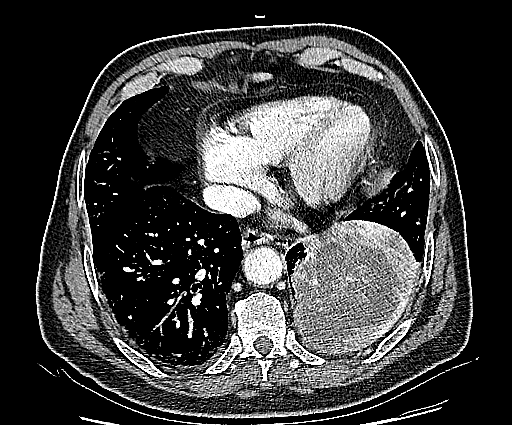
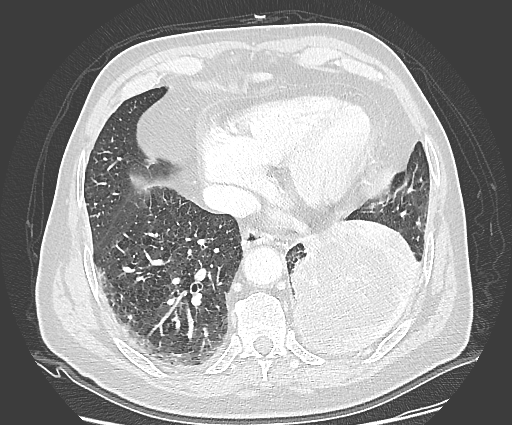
Thoracic CT, axial image, shown in a soft-tissue window and a lung window.
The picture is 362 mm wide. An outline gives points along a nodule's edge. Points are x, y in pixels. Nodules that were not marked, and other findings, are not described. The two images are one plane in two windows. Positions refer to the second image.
This slice shows a solid mass of about 102 x 86 mm in the left lung, posterior. It is of uniform soft-tissue density and hides the vessels within it. It is of soft-tissue attenuation, about 70 HU. Its outline runs through 403,236 378,223 353,221 330,226 309,238 308,254 291,277 297,299 296,323 310,346 322,352 360,349 395,323 416,281 414,257.